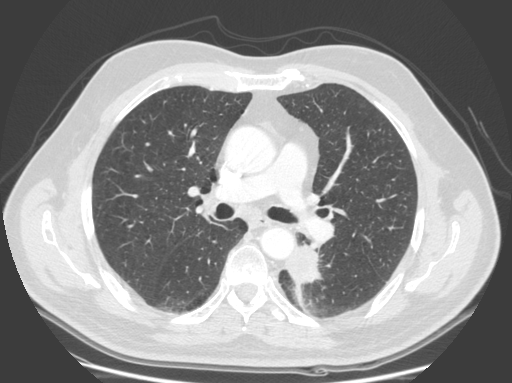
Chest CT, contrast-enhanced, axial slice, lung window (level -600, width 1600 HU).
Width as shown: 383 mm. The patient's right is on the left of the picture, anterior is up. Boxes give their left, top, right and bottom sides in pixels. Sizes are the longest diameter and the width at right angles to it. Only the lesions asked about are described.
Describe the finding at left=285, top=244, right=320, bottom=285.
Solid mass in the mid zone of the left lung, posteriorly, abutting the mediastinal or hilar structures, about 32 by 28 mm. It is dense throughout, with no ground-glass part.